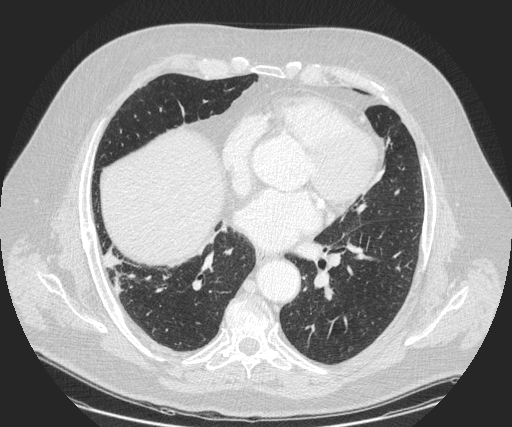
Chest CT, contrast-enhanced, axial image at the level of the lower lung zones, lung window (level -500, width 1500 HU).
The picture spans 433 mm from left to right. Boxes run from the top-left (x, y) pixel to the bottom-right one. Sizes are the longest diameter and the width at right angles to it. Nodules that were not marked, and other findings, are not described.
Description: Solid nodule in the right lower lobe, about 1.3 x 1.2 cm. Its bounding box is (104, 254) to (117, 267).